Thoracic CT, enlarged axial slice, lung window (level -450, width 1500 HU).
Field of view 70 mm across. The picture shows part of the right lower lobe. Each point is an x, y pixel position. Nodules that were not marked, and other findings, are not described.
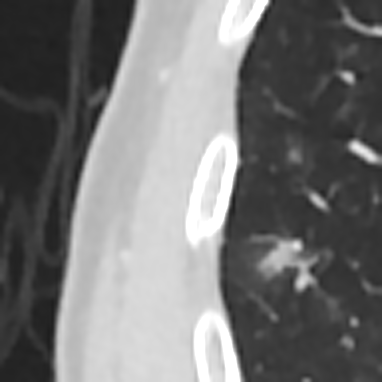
{"findings": "This slice shows two pulmonary nodules. (1) 9 by 6 mm solid pulmonary nodule in the right lower lobe, peripheral, at (284, 255). (2) Pulmonary nodule, 3 mm, in the right lung, at (297, 157)."}